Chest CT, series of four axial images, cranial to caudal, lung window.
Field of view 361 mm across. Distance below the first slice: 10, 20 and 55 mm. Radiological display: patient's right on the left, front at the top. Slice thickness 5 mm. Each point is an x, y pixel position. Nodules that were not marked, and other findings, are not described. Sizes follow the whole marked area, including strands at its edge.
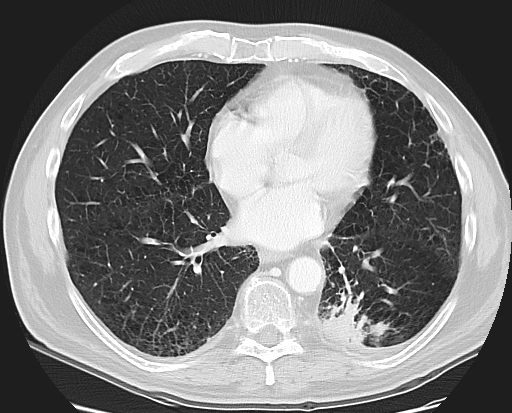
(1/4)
Solid mass in the left lung, posteriorly, about 47 x 33 mm. Location on the image: (342, 330).
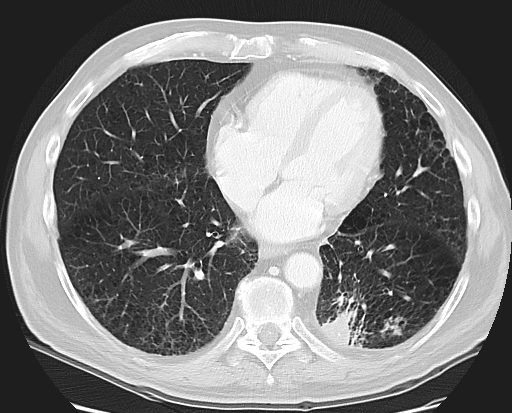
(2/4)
This slice shows two pulmonary nodules. (1) Solid mass, 23 x 20 mm, in the left lung, posteriorly, at (339, 329). (2) Nodule, 9 x 7 mm, in the left lower lobe, posteriorly, subpleural, at (396, 328).
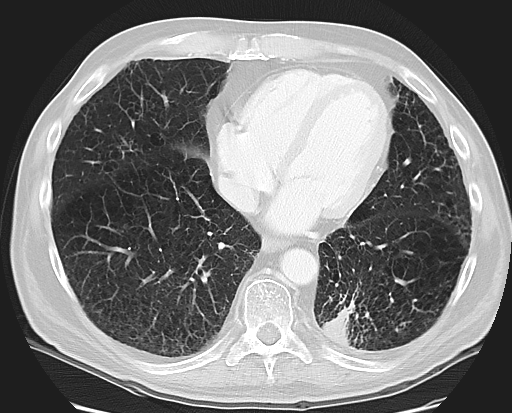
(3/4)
Solid mass in the left lung, posterior, about 27 x 19 mm. It lies at (337, 330).
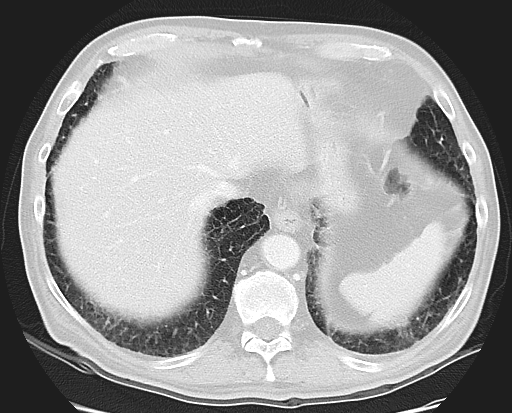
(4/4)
No nodule is marked on this slice.
Conclusion: Two lesions are seen on these slices in the left lung.